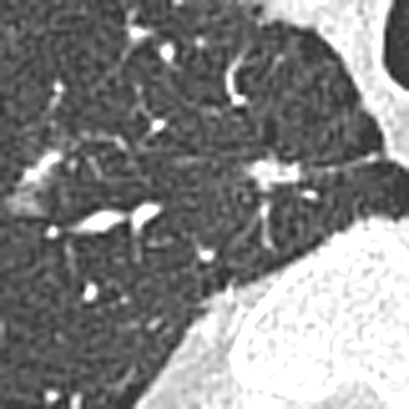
Chest CT, enlarged transverse slice, lung window settings.
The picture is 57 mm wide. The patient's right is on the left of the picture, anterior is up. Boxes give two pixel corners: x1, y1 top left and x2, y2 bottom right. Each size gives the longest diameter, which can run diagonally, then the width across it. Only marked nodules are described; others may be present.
FINDINGS: A solid lung nodule is seen in the lung, away from the chest wall; it measures about 0.7 x 0.5 cm on this slice. Location on the image: x1=252 y1=157 x2=302 y2=191.